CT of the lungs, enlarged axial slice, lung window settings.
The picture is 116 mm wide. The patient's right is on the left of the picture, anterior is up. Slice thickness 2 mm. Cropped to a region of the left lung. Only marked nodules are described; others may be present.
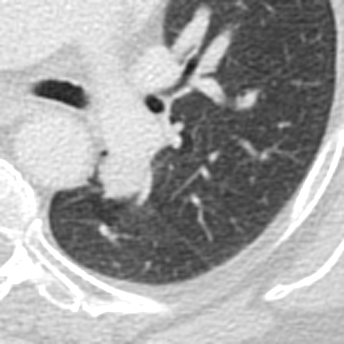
Findings: This slice shows a solid nodule of about 20 by 18 mm in the left lung.